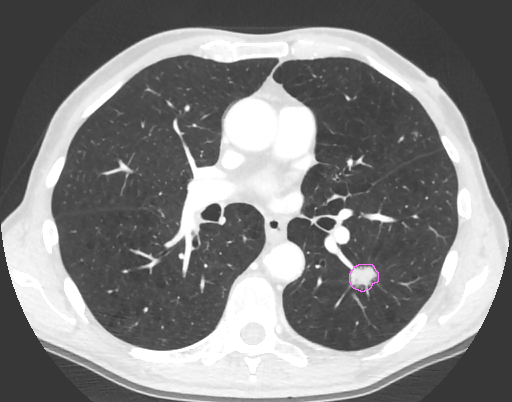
CT of the lungs with intravenous contrast, transverse slice, lung window.
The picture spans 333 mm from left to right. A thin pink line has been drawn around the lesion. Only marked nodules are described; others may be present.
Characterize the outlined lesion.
This slice shows a solid nodule of about 19 by 17 mm in the left mid zone, posteriorly, surrounded by aerated lung.